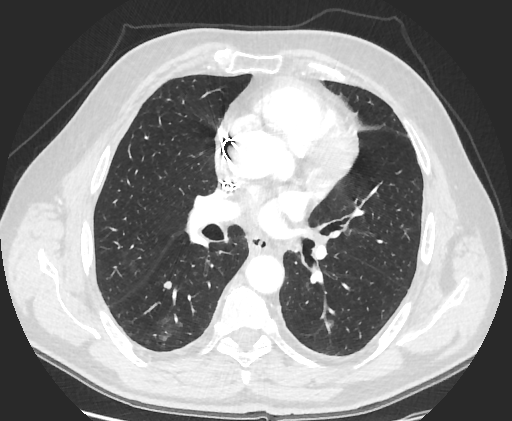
CT of the chest with intravenous contrast, axial slice through the mid lungs, lung window (level -550, width 1400 HU).
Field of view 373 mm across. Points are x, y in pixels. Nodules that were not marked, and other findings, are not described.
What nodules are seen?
Two nodules are seen on this slice. (1) 0.7 x 0.6 cm solid nodule in the right mid lung, posteriorly, away from the chest wall, at (169, 284). (2) Nodule, 0.5 x 0.5 cm, in the left mid zone, posterior, surrounded by aerated lung, at (331, 323).